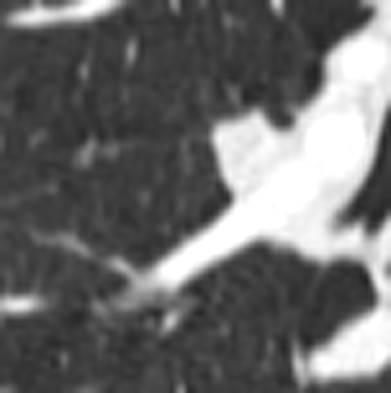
CT of the chest, enlarged coronal reformatted image, lung window settings.
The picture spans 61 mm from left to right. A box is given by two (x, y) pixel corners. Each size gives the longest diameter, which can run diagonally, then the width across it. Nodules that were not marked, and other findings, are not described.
- Findings: There is a round solid nodule in the lung, measuring about 12 x 11 mm.
- Position: (216, 110)-(281, 179).
- Impression: 12 mm solid nodule in the lung.